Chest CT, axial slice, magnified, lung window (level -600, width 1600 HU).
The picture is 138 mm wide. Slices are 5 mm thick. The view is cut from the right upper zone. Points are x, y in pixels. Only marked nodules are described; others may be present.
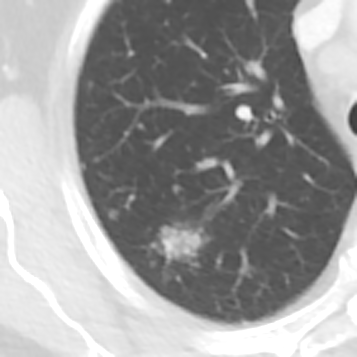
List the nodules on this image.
Two nodules are seen on this slice. (1) 4 mm lung nodule in the right lung, at (112, 216). (2) Lung nodule, 23 by 19 mm, in the right upper lung, at (183, 247).